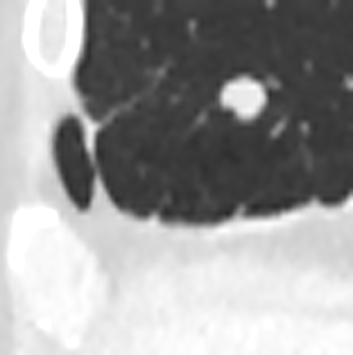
Thoracic CT, enlarged coronal reformatted image, lung window.
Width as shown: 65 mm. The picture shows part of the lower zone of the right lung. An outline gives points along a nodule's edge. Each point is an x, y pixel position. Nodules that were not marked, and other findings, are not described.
Findings: There is a rounded solid nodule in the lower zone of the right lung, measuring about 0.9 x 0.9 cm. It is dense throughout, with no ground-glass part. Its outline runs through 239,75 224,88 222,103 242,121 253,122 265,106 266,88 253,75.
Summary: Right lower zone: solid nodule, 0.9 cm in average diameter.